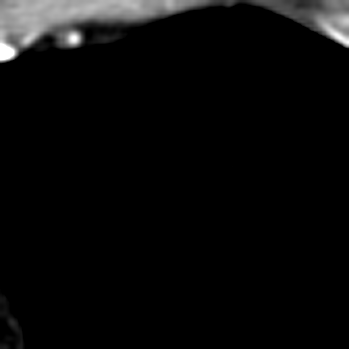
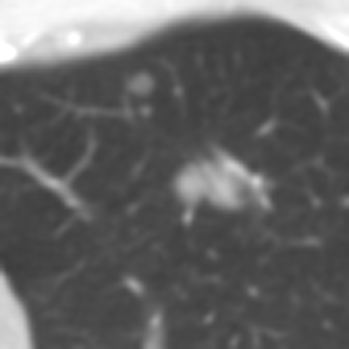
CT of the chest, enlarged axial image, mediastinal window, then lung window.
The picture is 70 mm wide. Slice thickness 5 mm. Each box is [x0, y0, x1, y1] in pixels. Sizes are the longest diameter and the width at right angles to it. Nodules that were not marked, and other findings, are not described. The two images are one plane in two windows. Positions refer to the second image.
On this image: Two nodules are seen on this slice. (1) 0.6 x 0.5 cm nodule, peripheral, within [129, 71, 157, 95]. (2) 1.5 x 1.1 cm nodule, away from the chest wall, within [179, 158, 248, 215].
Conclusion: Two pulmonary nodules, the largest 1.5 cm on this slice.